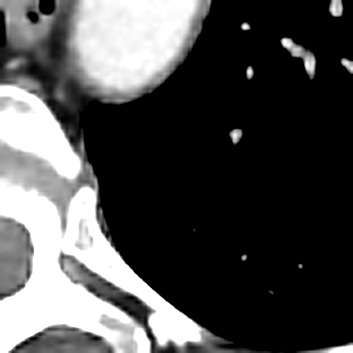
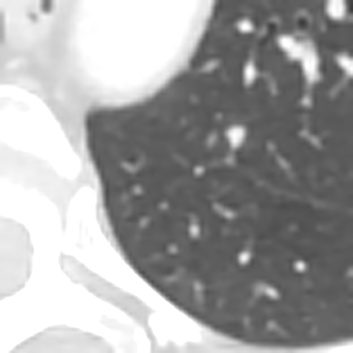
Thoracic CT, targeted transverse slice, shown in a soft-tissue window and a lung window.
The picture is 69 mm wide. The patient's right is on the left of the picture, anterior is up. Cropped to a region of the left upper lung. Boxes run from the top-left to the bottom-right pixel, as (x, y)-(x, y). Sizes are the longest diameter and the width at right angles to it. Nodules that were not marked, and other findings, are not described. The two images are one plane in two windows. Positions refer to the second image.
{"findings": "There is a nodule in the left upper zone, away from the chest wall, measuring about 5 mm.", "position": "It lies within (227, 127)-(248, 153).", "impression": "Left upper zone: nodule, 5 mm in average diameter."}